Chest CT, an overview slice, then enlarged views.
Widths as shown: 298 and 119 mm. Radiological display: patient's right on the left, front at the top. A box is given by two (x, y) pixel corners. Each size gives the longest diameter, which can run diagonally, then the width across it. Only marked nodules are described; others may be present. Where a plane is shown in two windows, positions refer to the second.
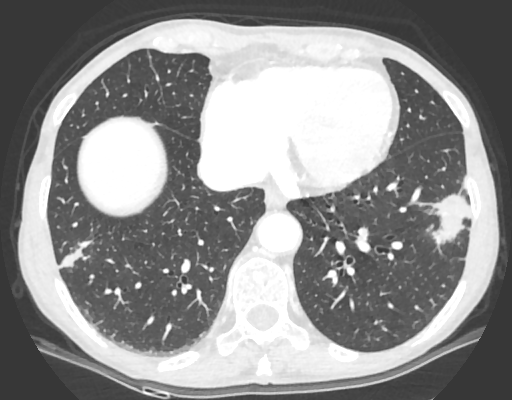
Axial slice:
There is a solid nodule in the left lower zone, measuring about 2.6 x 1.8 cm. Location on the image: (439, 195)-(469, 238).
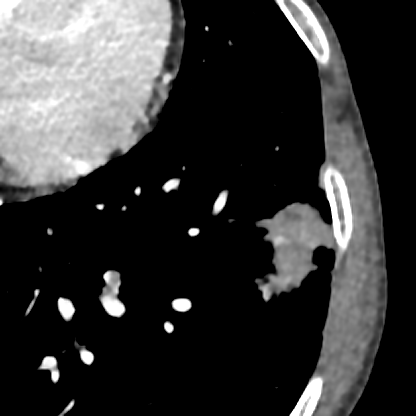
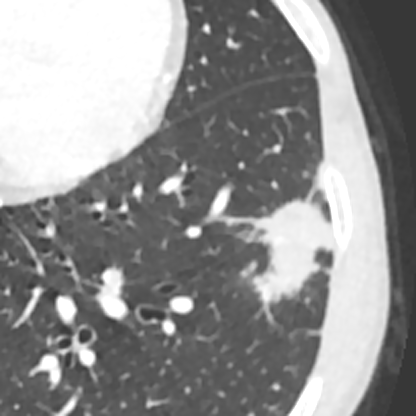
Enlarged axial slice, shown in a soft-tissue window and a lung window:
Solid nodule in the lung, about 2.6 x 1.8 cm. On the soft-tissue window it remains visible, about 50 HU. Its bounding box is (267, 203)-(329, 291).
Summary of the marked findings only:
Solid nodule in the left lower lung, up to 2.6 cm on these images.